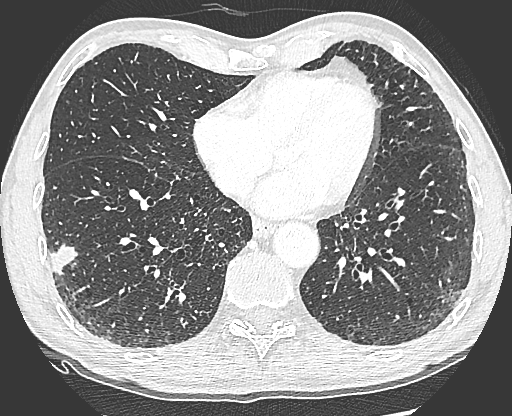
CT of the chest, axial image, lung window (level -600, width 1500 HU).
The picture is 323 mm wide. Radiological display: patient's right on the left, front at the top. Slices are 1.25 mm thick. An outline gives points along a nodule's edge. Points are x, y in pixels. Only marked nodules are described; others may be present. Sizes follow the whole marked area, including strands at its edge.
FINDINGS: An irregular solid lung nodule is seen in the right lower zone, against the costal pleura; it measures about 21 x 17 mm on this slice. It is of uniform soft-tissue density and hides the vessels within it. Its edge follows (64, 243) (61, 244) (55, 253) (51, 254) (52, 270) (60, 276) (64, 274) (62, 268) (78, 255) (78, 253) (74, 250) (74, 247) (66, 247).
IMPRESSION: Right lower lung: solid lung nodule, 21 mm.